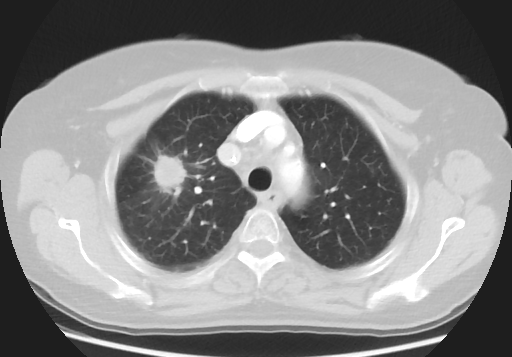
Chest CT, contrast-enhanced, axial image at the level of the upper lung zones, lung window (level -450, width 1500 HU).
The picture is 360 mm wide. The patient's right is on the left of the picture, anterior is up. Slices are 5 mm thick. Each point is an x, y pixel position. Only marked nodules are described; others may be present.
{"findings": "Solid nodule in the right upper lobe, about 24 x 22 mm.", "position": "(168, 172).", "impression": "Right upper lobe: solid nodule, 24 mm."}